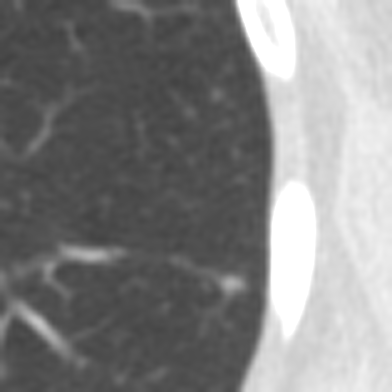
CT of the chest, targeted axial slice, lung window settings.
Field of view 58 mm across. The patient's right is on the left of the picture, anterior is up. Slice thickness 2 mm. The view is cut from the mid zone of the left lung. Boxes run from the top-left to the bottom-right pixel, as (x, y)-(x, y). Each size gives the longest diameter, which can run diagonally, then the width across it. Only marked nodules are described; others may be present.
A pulmonary nodule is seen in the mid zone of the left lung, close to the pleura; it measures about 0.4 x 0.3 cm on this slice. Its bounding box is (223, 278)-(247, 297).